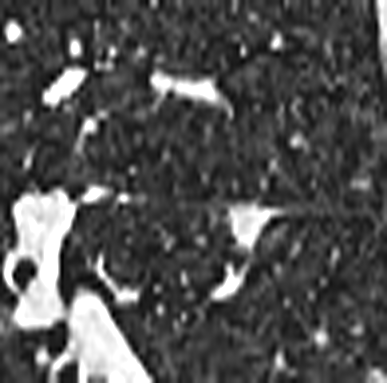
CT of the chest, coronal reformatted image, magnified, lung window settings.
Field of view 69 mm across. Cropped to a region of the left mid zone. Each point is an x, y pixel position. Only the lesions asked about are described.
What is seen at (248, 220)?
Solid nodule in the left mid zone, about 8 mm. It is of uniform soft-tissue density and hides the vessels within it.